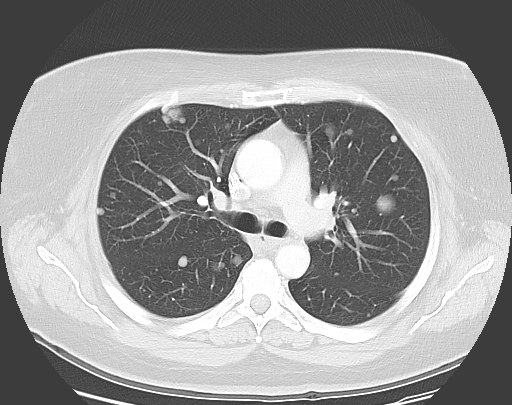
CT of the lungs, axial slice, lung window (level -600, width 1600 HU).
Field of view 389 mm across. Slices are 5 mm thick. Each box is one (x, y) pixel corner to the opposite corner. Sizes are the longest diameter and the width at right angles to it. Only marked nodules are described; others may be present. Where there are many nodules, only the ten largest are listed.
Numerous pulmonary nodules are seen on this slice. (1) Lung nodule, 7 mm, in the right lung, within (97, 207) to (105, 214). (2) Lung nodule, 18 x 14 mm, in the right mid zone, anterior, within (162, 108) to (185, 125). (3) Lung nodule, 11 x 8 mm, in the right lung, posteriorly, away from the chest wall, within (177, 255) to (186, 268). (4) Lung nodule, 6 mm, in the right lung, anterior, within (194, 138) to (200, 146). (5) Lung nodule, 8 x 6 mm, in the mid zone of the right lung, posterior, within (217, 261) to (224, 270). (6) Lung nodule, 10 x 8 mm, in the right lung, posteriorly, within (231, 253) to (241, 265). (7) Lung nodule, 12 x 9 mm, in the mid zone of the left lung, anteriorly, within (323, 124) to (334, 139). (8) 14 x 13 mm lung nodule in the mid zone of the left lung, within (377, 196) to (393, 212). (9) 8 x 6 mm lung nodule in the left lung, anteriorly, within (389, 133) to (397, 143). (10) Lung nodule, 6 mm, in the left lung, away from the chest wall, within (391, 174) to (398, 181).